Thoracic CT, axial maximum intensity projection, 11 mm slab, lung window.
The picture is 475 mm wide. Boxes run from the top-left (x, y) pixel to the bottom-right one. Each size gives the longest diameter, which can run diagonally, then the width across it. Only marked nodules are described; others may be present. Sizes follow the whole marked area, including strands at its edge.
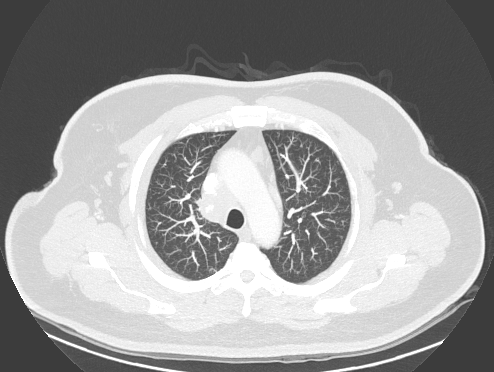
{"findings": "This projection shows a solid lesion of about 53 by 44 mm in the right upper zone.", "position": "Its bounding box is (196, 173) to (242, 227).", "impression": "Right upper zone: solid lesion, 53 mm."}